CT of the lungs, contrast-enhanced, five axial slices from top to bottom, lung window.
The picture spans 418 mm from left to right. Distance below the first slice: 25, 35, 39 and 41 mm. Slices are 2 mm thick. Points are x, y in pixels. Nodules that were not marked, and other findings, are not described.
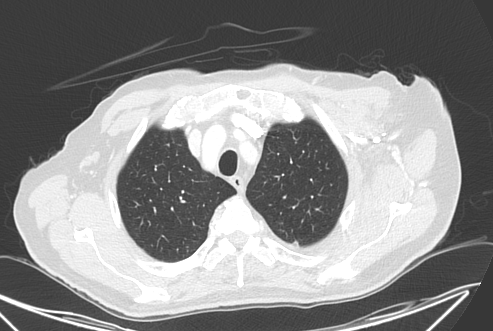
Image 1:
This slice shows a nodule of about 6 by 4 mm in the left upper lung, posterior. It lies at (296, 242).
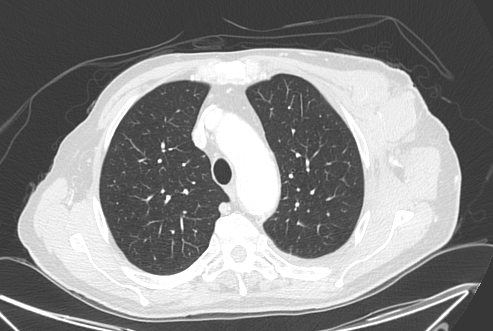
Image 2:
This slice shows a nodule of about 3 mm in the upper zone of the right lung. Location on the image: (204, 156).
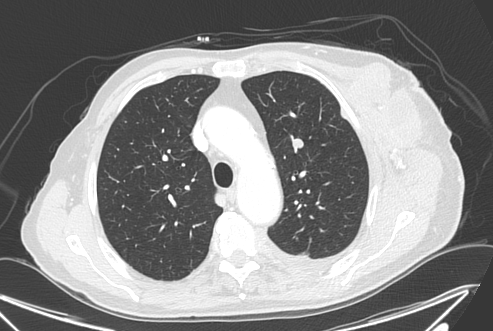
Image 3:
Round solid nodule in the left upper zone, away from the chest wall, about 9 mm. Position: (298, 143).
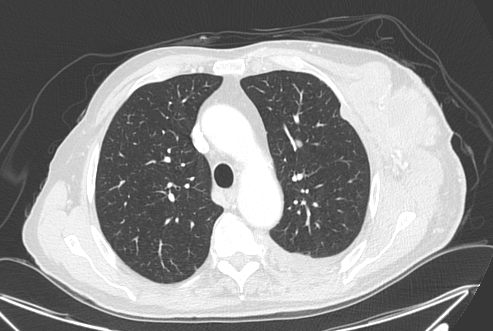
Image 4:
There is a solid nodule in the upper zone of the left lung, measuring about 8 by 5 mm. It lies at (299, 143).
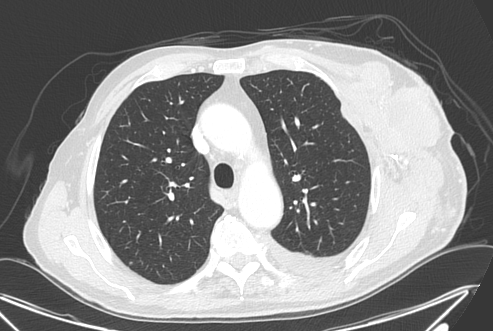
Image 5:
A nodule is seen in the upper zone of the right lung, posteriorly; it measures about 3 mm on this slice. Position: (131, 263).
IMPRESSION: These slices show multiple nodules in both lungs.